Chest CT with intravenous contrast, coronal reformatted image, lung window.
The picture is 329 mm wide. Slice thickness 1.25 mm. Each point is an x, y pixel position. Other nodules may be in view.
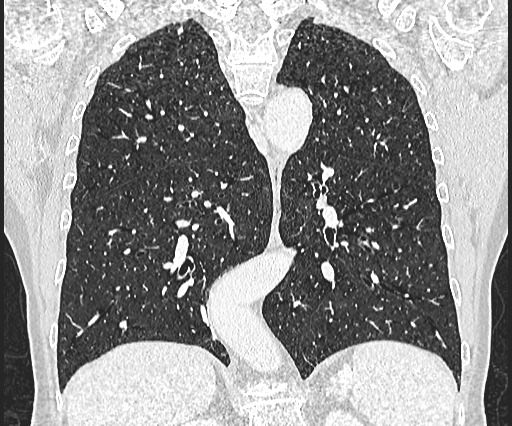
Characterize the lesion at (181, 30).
Nodule in the right upper lobe, about 4 mm.